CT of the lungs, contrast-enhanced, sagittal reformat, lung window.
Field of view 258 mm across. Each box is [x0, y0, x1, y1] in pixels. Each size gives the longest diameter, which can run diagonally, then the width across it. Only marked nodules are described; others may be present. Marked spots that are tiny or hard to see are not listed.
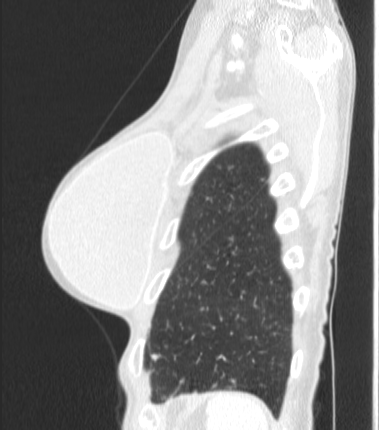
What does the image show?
Nodule in the basal zone, anteriorly, about 0.7 x 0.5 cm.
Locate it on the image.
Position: [150, 353, 160, 359].